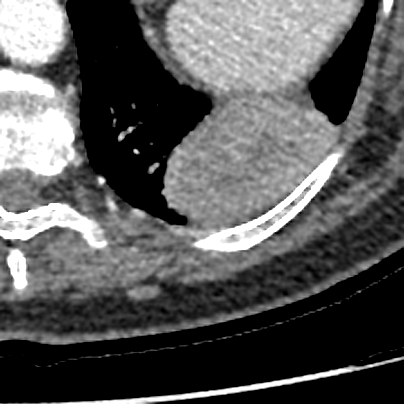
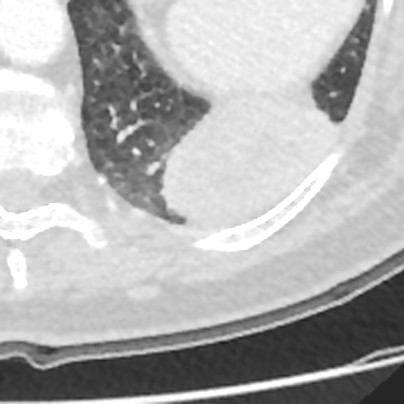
CT of the chest, enlarged transverse slice, mediastinal window, then lung window.
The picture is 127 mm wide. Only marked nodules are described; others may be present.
On this image: This slice shows an oval solid mass of about 6.0 x 3.6 cm in the lung. It is of uniform soft-tissue density and hides the vessels within it. On the soft-tissue window it remains visible, about 60 HU.
Conclusion: 6.0 cm solid mass in the lung.